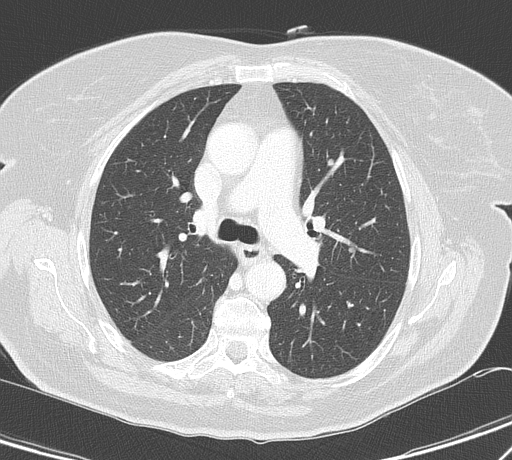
CT of the lungs, axial image, lung window settings.
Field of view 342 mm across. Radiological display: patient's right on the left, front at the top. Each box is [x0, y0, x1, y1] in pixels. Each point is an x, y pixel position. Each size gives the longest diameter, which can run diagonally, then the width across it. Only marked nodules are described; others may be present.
FINDINGS: This slice shows two pulmonary nodules. (1) Pulmonary nodule, 0.7 x 0.5 cm, in the left lung, anterior, away from the chest wall, within [327, 159, 334, 167]. (2) 0.4 x 0.4 cm pulmonary nodule in the left lung, at (352, 250).
Conclusion: Multiple pulmonary nodules in the left lung, up to 0.7 cm here.